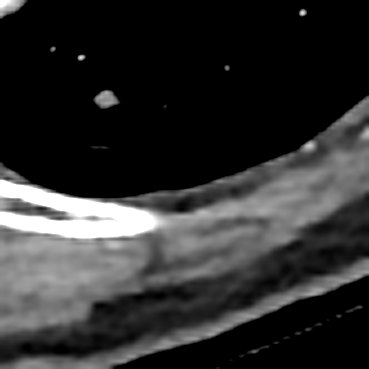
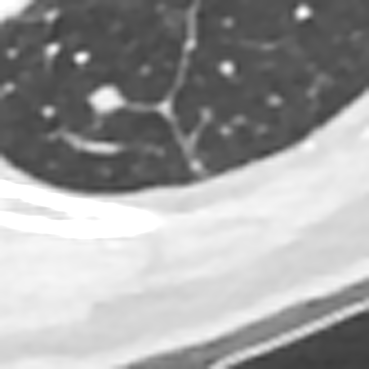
Chest CT, enlarged axial image, shown in a soft-tissue window and a lung window.
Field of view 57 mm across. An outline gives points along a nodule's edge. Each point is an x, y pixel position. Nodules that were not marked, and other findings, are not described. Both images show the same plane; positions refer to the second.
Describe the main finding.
Nodule in the lung, about 6 mm.
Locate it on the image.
Outline: 119,86 104,85 89,100 100,119 127,109.